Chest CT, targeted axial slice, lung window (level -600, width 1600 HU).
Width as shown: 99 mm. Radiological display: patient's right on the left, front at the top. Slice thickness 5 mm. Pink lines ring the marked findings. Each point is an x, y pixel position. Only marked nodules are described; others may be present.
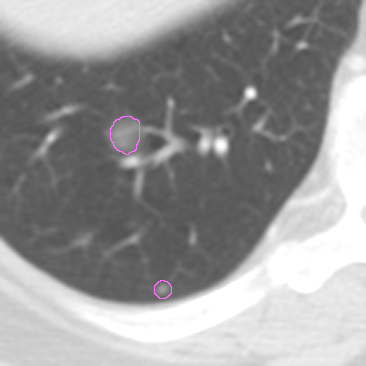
FINDINGS: Two nodules are seen on this slice. (1) 0.9 x 0.7 cm solid nodule, at (125, 133). (2) Nodule, 0.4 x 0.4 cm, at (162, 289).
Summary: Two pulmonary nodules, the largest 0.9 cm on this slice.